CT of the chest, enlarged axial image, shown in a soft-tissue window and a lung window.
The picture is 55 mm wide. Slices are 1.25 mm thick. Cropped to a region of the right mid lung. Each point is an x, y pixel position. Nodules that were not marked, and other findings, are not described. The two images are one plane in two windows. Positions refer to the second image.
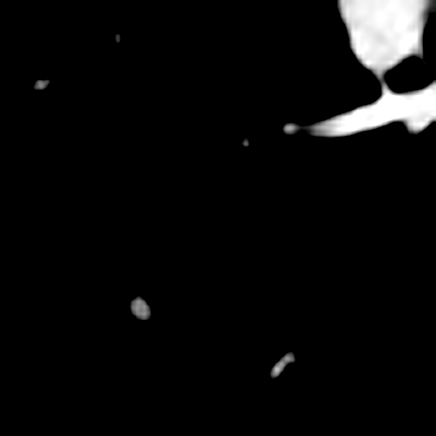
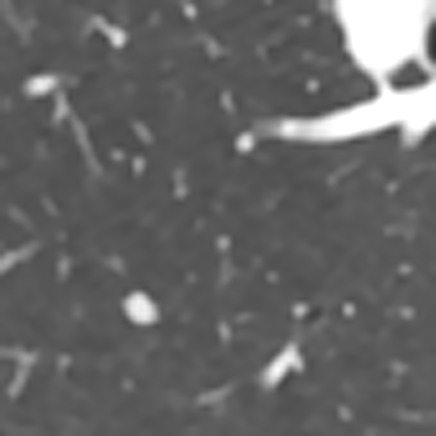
Description: There is a nodule in the mid zone of the right lung, away from the chest wall, measuring about 5 mm. Location on the image: (142, 307).
Summary: Right mid zone: nodule, mean diameter 5 mm.